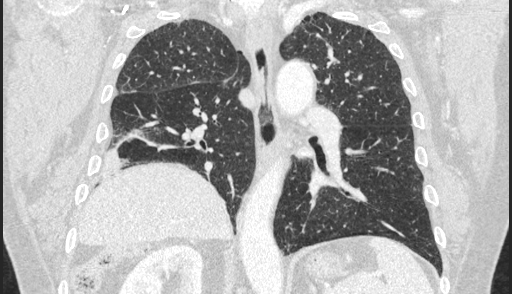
Chest CT, contrast-enhanced, coronal reformat, lung window.
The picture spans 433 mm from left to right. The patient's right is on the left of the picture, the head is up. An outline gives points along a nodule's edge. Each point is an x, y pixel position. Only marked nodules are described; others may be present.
Solid nodule in the right lower lung, about 24 x 18 mm. Outline: 116,153 105,154 104,166 100,174 101,176 109,177 115,171 119,170 117,167 117,164 119,163 119,158.